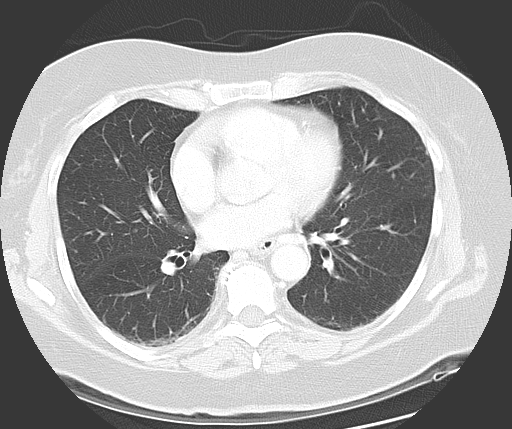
Chest CT, contrast-enhanced, axial slice, lung window.
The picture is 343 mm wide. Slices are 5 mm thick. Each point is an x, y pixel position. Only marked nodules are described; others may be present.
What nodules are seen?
There are two pulmonary nodules on this slice. (1) 4 mm lung nodule in the left lung, away from the chest wall, at (393, 175). (2) 3 mm lung nodule in the left lung, anteriorly, against the costal pleura, at (427, 153).